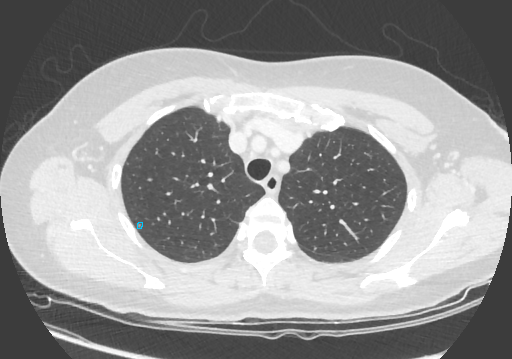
CT of the chest, axial slice, lung window.
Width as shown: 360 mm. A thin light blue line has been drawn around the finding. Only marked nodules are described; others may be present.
{"findings": "There is a pulmonary nodule in the right lung, posteriorly, measuring about 4 mm.", "impression": "Right lung: pulmonary nodule, mean diameter 3 mm."}